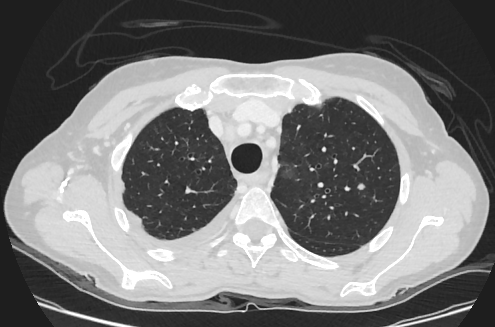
Thoracic CT with intravenous contrast, an overview slice, then enlarged views.
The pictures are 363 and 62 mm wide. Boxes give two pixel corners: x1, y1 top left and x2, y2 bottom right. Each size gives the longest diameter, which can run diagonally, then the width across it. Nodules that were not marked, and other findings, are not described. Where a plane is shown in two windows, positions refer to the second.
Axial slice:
Solid pulmonary nodule in the left upper lobe, surrounded by aerated lung, about 6 mm. Location on the image: x1=357 y1=183 x2=365 y2=190.
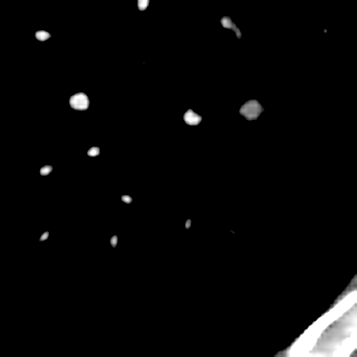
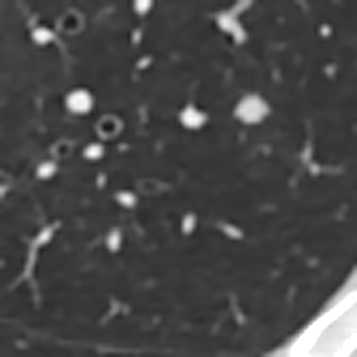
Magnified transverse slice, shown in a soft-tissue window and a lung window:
There is a solid pulmonary nodule in the left upper lobe, surrounded by aerated lung, measuring about 6 mm. Position: x1=234 y1=94 x2=271 y2=126.
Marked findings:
Solid pulmonary nodule in the left upper lobe, up to 6 mm on these images.